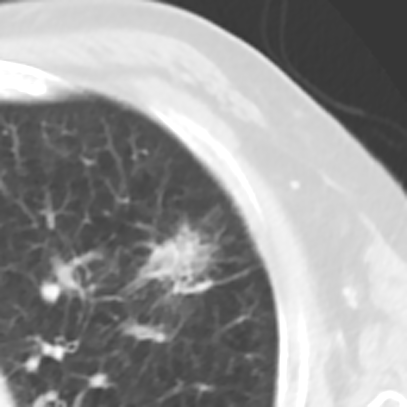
Chest CT, axial image, magnified, lung window (level -600, width 1500 HU).
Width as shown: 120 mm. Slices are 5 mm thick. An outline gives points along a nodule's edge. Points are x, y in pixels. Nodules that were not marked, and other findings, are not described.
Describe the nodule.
There is a solid mass in the lung, measuring about 2.6 x 2.0 cm.
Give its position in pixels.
Its outline runs through 218,244 184,215 170,233 162,236 150,248 138,276 176,285 192,285 208,272 218,253.